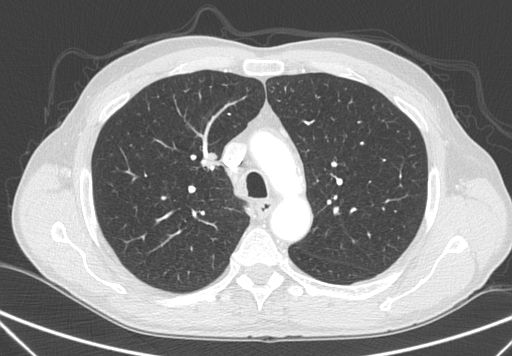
Chest CT with intravenous contrast, axial image, lung window settings.
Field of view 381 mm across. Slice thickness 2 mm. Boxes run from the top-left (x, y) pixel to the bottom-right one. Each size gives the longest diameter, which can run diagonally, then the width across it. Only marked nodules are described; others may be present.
- Findings: A solid nodule is seen in the upper zone of the right lung; it measures about 7 mm on this slice. It is larger on the slices above.
- Position: (209, 153) to (218, 160).